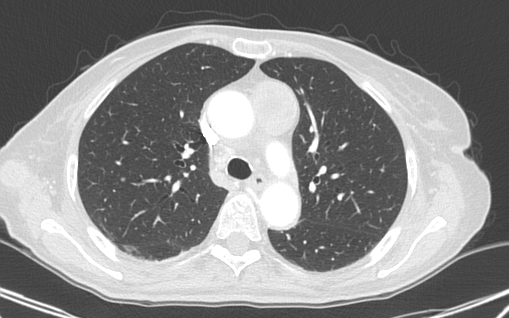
CT of the lungs, contrast-enhanced, five axial slices from top to bottom, lung window (level -600, width 1600 HU).
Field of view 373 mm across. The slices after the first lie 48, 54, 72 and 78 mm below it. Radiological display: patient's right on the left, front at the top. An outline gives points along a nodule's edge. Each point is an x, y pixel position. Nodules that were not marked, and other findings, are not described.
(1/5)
There is a pulmonary nodule in the right upper lobe, measuring about 4 mm. Location on the image: (123, 179).
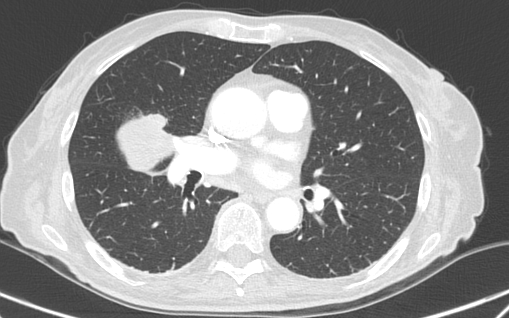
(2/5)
A solid lung mass is seen in the right lung; it measures about 46 x 44 mm on this slice. Its edge follows 161,115 151,115 138,119 121,128 118,132 117,138 131,168 137,172 141,173 146,172 160,160 175,151 171,135 162,129 165,124 165,119.
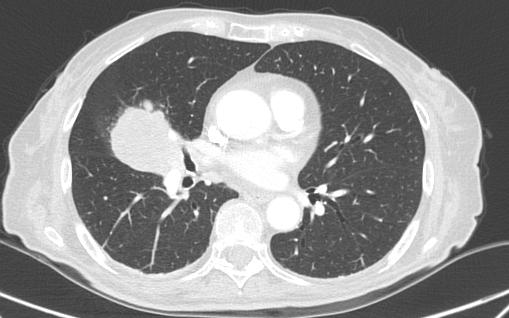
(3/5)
There is a solid lung mass in the right lung, measuring about 58 x 48 mm. It is of uniform soft-tissue density and hides the vessels within it. Its outline runs through 144,100 141,107 130,106 120,114 111,135 112,151 133,170 164,176 178,163 179,151 167,138 171,125 165,115 153,110 148,100.
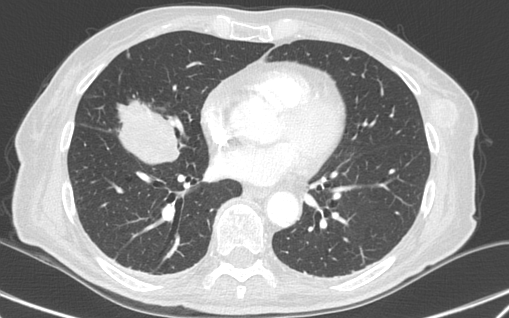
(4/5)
This slice shows a solid lung mass of about 59 x 37 mm in the right lung. Its outline runs through 118,104 121,127 117,137 129,153 147,165 172,162 178,157 178,138 173,125 167,119 136,100 127,105.
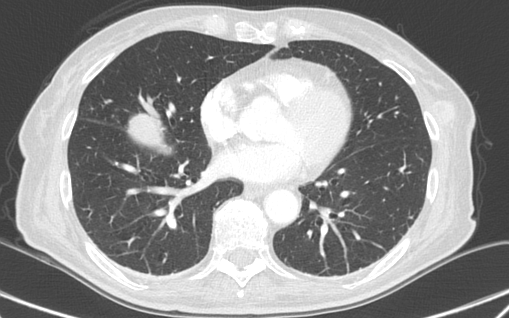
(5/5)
There is a solid lung mass in the right lung, measuring about 40 x 26 mm. It is larger on the slices above. Its edge follows 145,105 145,108 149,113 144,114 132,120 129,124 128,131 130,135 140,143 162,154 167,155 170,150 163,141 161,136 160,117 152,107.
IMPRESSION: These slices show multiple lesions in the right lung.